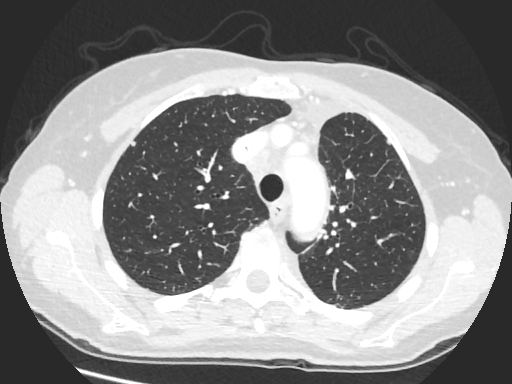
CT of the lungs, axial image, lung window (level -550, width 1400 HU).
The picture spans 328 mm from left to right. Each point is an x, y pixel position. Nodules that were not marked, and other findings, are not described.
Description: There are two pulmonary nodules on this slice. (1) 4 mm nodule in the right upper zone, anterior, against the costal pleura, at (134, 143). (2) Nodule, 4 mm, in the upper zone of the left lung, anterior, in contact with the chest wall pleura, at (389, 142).
IMPRESSION: Multiple pulmonary nodules in both lungs, up to 4 mm here.